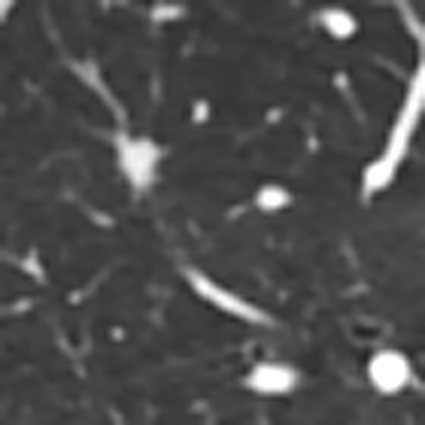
CT of the lungs, targeted axial slice, lung window (level -500, width 1500 HU).
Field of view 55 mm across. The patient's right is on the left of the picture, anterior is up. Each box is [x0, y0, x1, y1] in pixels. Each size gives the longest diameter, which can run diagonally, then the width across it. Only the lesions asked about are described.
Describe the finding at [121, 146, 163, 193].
Solid nodule in the lung, away from the chest wall, about 0.7 x 0.6 cm.